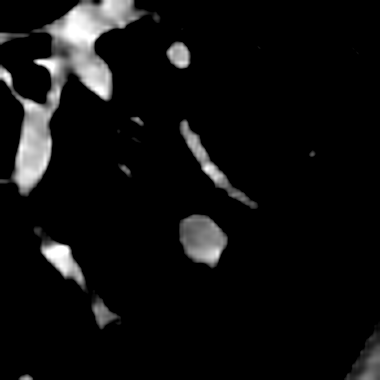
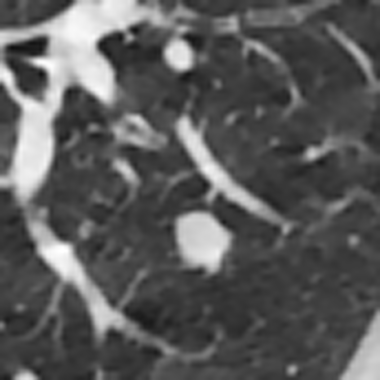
CT of the lungs, several views of one pulmonary nodule.
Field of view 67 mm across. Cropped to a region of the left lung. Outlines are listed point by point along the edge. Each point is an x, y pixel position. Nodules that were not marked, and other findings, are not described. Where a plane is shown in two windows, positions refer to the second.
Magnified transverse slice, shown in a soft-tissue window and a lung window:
There is a rounded solid pulmonary nodule in the left lung, away from the chest wall, measuring about 1.3 x 1.2 cm. Its outline runs through 174,217 172,256 178,268 221,275 238,242 232,226 213,212.
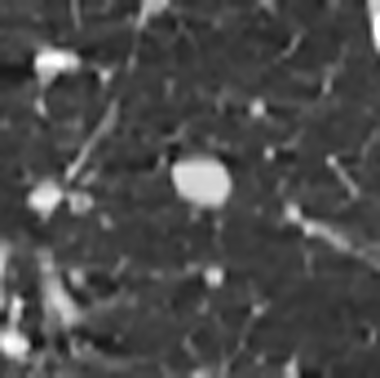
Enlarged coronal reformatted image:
At this level it is about 1.2 x 1.1 cm. Its edge follows 180,157 172,182 181,203 194,213 221,213 237,193 221,157.
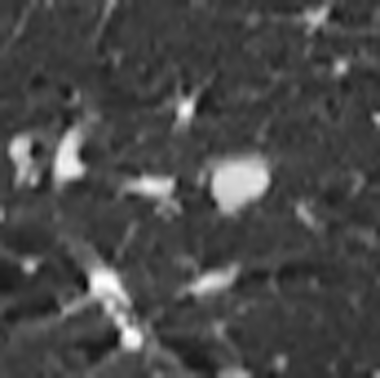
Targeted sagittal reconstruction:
The pulmonary nodule measures about 1.3 x 1.2 cm here. Its outline runs through 205,159 218,212 247,213 271,192 271,158.
Conclusion: Solid pulmonary nodule in the left lung. It is 1.3 x 1.2 cm at its widest and spans 10 mm craniocaudally.